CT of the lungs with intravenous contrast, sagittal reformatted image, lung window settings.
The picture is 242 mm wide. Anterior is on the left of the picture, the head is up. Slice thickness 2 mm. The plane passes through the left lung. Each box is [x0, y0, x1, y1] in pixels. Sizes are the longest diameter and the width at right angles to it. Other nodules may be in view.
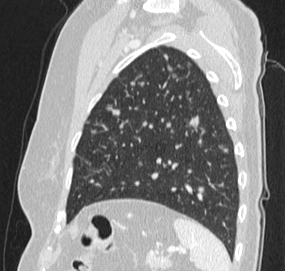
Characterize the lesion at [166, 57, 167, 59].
Pulmonary nodule in the upper zone of the left lung, about 0.2 x 0.2 cm.
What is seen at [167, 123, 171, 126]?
Pulmonary nodule in the left mid lung, about 0.4 x 0.4 cm.
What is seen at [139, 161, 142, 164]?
Pulmonary nodule in the left lung, about 0.4 x 0.4 cm.